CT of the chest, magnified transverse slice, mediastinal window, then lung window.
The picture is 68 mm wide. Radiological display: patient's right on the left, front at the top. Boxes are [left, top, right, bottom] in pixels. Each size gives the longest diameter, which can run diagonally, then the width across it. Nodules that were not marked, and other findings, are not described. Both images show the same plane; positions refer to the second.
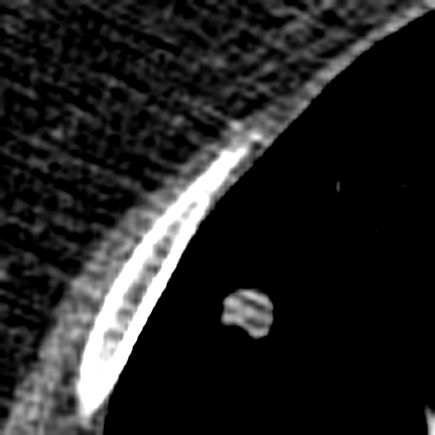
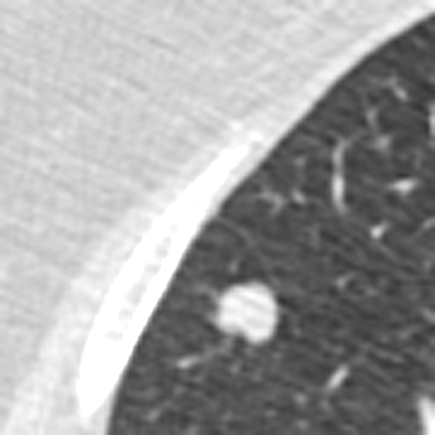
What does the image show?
Solid nodule in the lung, close to the pleura, about 1.1 x 1.0 cm.
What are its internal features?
It lies about 7 mm from the chest wall pleura.
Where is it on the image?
Position: [218, 280, 279, 347].